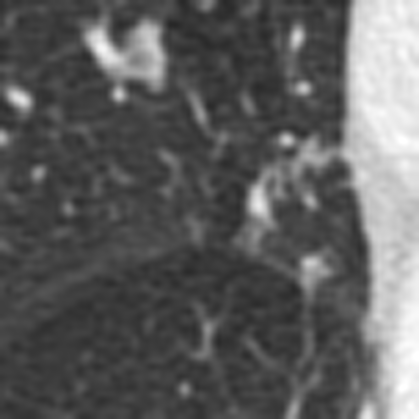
Chest CT, series of three enlarged axial images, cranial to caudal, lung window settings.
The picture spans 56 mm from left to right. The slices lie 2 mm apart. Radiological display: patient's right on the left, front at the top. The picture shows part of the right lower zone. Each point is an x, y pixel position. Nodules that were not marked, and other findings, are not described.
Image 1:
Two nodules are seen on this slice. (1) Solid nodule, 9 by 6 mm, in the right lung, away from the chest wall, at (149, 44). (2) 6 by 4 mm solid nodule in the right lower lung, at (259, 221).
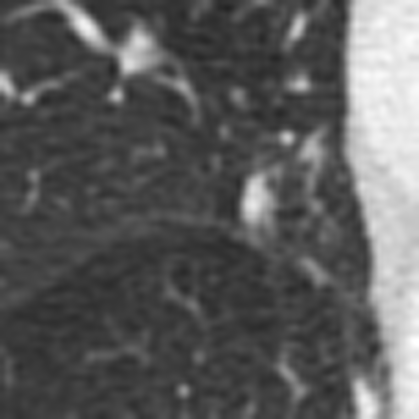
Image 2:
Two nodules are seen on this slice. (1) Solid nodule, 7 by 5 mm, in the right lung, surrounded by aerated lung, at (140, 49). (2) 7 by 5 mm solid nodule in the right lower zone, surrounded by aerated lung, at (260, 199).
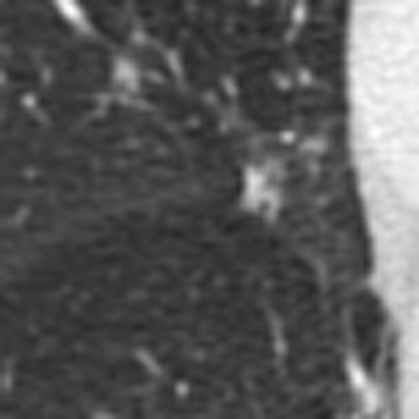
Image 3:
There is a solid nodule in the lower zone of the right lung, away from the chest wall, measuring about 7 mm. It lies at (261, 187).
Summary: Multiple pulmonary nodules in the right lung.